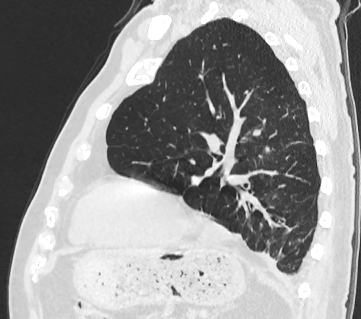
CT of the chest, sagittal reformat, lung window (level -550, width 1400 HU).
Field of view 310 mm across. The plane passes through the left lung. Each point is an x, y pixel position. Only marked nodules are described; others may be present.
- Findings: There is a nodule in the left lung, posterior, measuring about 4 mm.
- Position: It lies at (267, 148).